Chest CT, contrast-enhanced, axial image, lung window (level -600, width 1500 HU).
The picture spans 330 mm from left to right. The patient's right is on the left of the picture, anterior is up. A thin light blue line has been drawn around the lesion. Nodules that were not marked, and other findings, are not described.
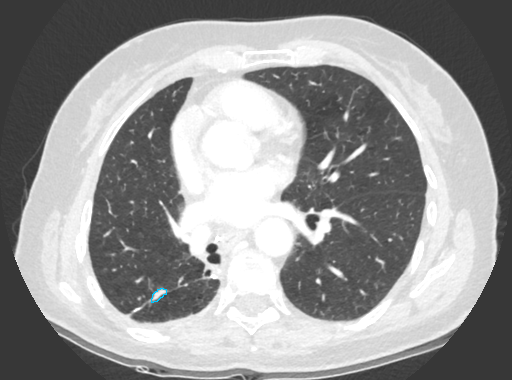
- Findings: This slice shows a solid lung nodule of about 1.1 x 0.5 cm in the right lung, posterior.
- Appearance: It is dense throughout, with no ground-glass part.